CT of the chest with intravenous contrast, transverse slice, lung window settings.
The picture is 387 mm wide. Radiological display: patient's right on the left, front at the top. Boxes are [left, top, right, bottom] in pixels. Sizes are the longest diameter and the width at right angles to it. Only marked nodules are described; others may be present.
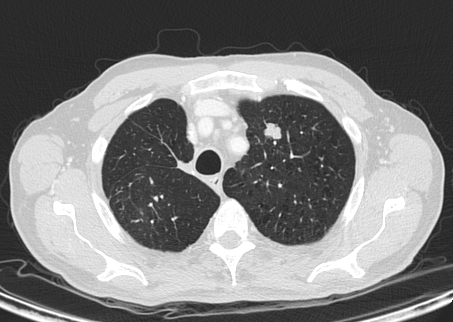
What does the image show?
A solid nodule is seen in the left upper lobe, anteriorly, away from the chest wall; it measures about 18 by 14 mm on this slice.
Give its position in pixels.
Its bounding box is [265, 123, 281, 139].